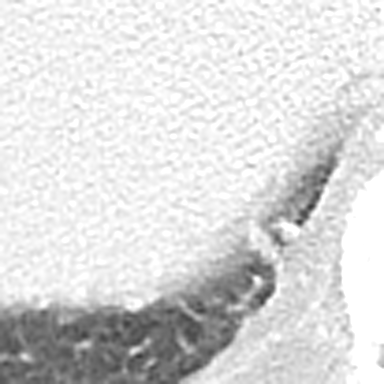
CT of the lungs, axial image, magnified, lung window settings.
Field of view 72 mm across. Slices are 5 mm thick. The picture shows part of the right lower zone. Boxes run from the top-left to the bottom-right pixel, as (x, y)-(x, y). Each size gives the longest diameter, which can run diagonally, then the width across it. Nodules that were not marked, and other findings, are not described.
Irregular nodule or cluster of touching nodules in the right lower lung, about 12 by 9 mm. It lies within (246, 220)-(297, 271).